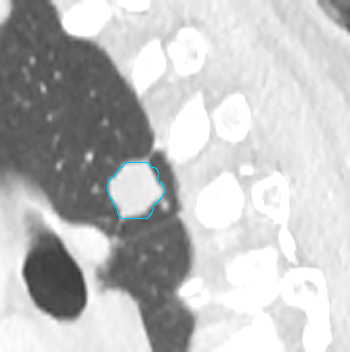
Thoracic CT, enlarged sagittal reconstruction, lung window settings.
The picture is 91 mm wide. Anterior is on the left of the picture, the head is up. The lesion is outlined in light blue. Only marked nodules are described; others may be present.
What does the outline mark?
This plane shows a solid nodule of about 15 x 14 mm in the lung.